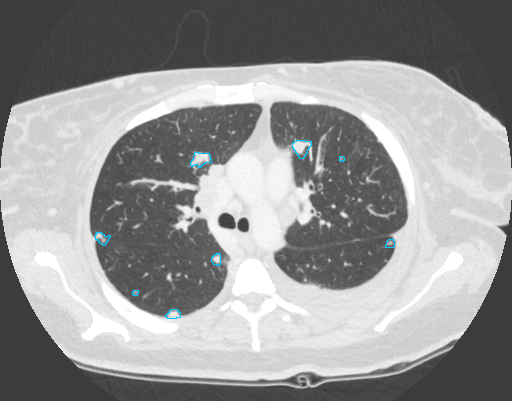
CT of the lungs, contrast-enhanced, transverse slice, lung window (level -600, width 1600 HU).
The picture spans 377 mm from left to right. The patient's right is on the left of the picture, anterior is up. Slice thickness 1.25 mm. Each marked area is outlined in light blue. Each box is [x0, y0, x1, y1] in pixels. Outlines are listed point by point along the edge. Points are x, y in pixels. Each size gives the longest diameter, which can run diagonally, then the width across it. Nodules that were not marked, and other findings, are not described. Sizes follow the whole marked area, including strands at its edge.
{"findings": "At least eight nodules are seen on this slice. (1) Irregular nodule or cluster of touching nodules, 10 x 9 mm, in the right lung, abutting the pleura, within [96, 233, 109, 244]. (2) Nodule, 4 mm, in the right lung, posteriorly, subpleural, at (135, 292). (3) 10 x 6 mm nodule in the right lung, posterior, abutting the pleura, within [166, 310, 179, 317]. (4) Cluster of touching nodules or irregular nodule, 15 x 11 mm, in the right lung, anterior, outline 191,165 197,163 199,166 205,161 210,161 208,154 195,153. (5) 8 x 6 mm nodule in the right lung, posteriorly, within [212, 254, 219, 264]. (6) 14 x 12 mm nodule in the left lung, anterior, outline 310,142 297,141 293,144 294,148 300,157 304,155. (7) Nodule, 3 mm, in the left lung, at (341, 158). (8) Nodule, 6 mm, in the left lung, posterior, within [386, 240, 393, 246].", "impression": "Multiple pulmonary nodules in both lungs, up to 15 mm here."}